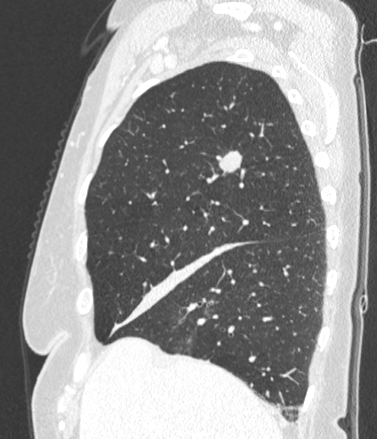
CT of the lungs, sagittal reformat, lung window settings.
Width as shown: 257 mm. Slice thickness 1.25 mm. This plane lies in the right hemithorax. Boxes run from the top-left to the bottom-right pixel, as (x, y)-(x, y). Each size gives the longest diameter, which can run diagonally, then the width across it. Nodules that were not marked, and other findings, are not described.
There is a solid nodule in the right lung, measuring about 1.8 x 1.3 cm. It is dense throughout, with no ground-glass part. Location on the image: (220, 151)-(241, 173).